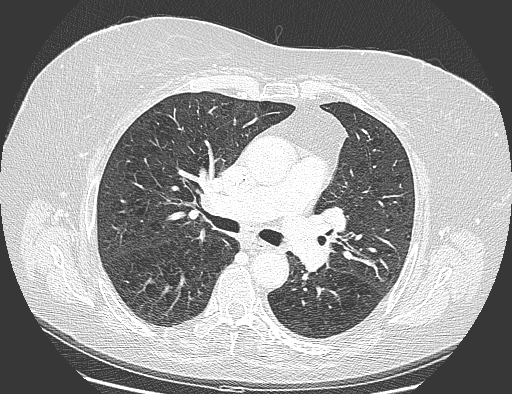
Chest CT, five axial slices from top to bottom, lung window settings.
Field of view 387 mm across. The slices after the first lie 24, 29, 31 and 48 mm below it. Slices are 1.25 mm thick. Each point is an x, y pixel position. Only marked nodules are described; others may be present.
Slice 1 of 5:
No nodule is marked on this slice.
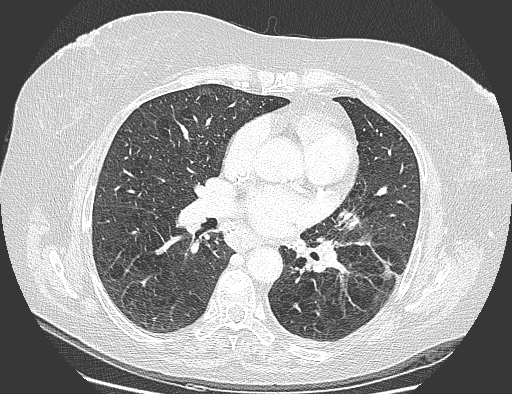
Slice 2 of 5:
A solid nodule is seen in the left mid zone, posterior, close to the pleura; it measures about 1.4 x 1.0 cm on this slice. Position: (388, 272).
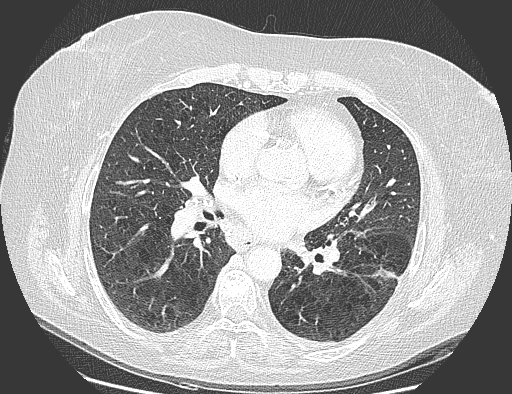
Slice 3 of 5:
The nodule measures about 1.3 x 0.7 cm here. Location on the image: (389, 274).
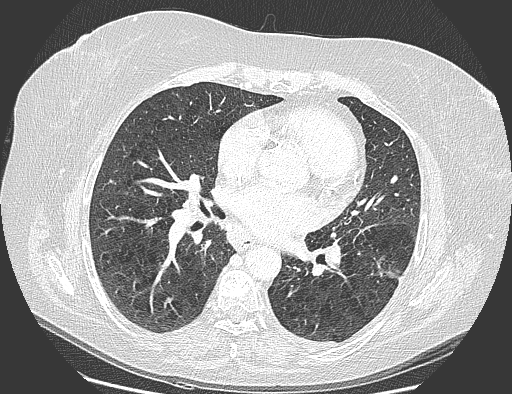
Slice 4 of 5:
At this level it is about 0.7 x 0.5 cm. Location on the image: (389, 274).
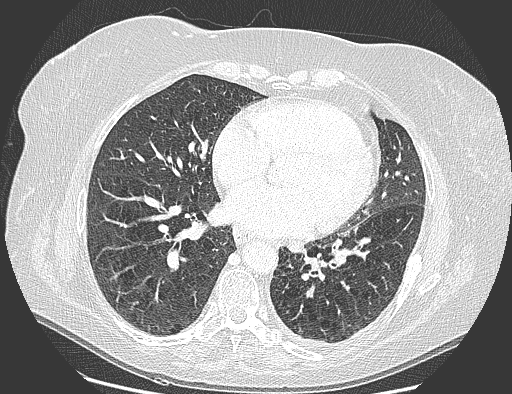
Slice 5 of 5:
No nodule is marked on this slice.
Conclusion: Solid nodule in the mid zone of the left lung, up to 1.4 cm on these images.